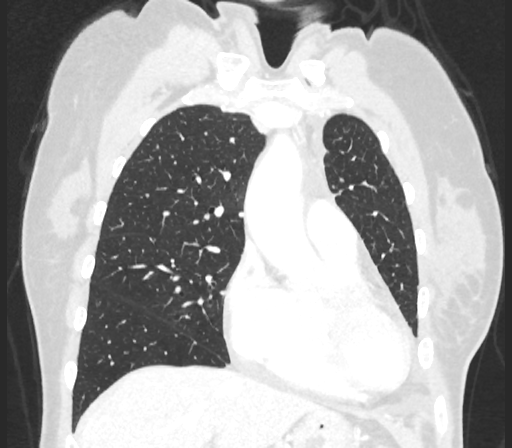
CT of the lungs, contrast-enhanced, coronal reformat, lung window.
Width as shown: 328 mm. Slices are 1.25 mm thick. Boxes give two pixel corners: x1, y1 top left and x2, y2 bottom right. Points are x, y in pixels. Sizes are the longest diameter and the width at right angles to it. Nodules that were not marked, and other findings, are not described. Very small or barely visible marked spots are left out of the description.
This plane shows at least two nodules. (1) Nodule, 3 mm, in the right mid zone, at (123, 237). (2) 4 mm nodule in the right mid lung, within x1=204 y1=214 x2=210 y2=219.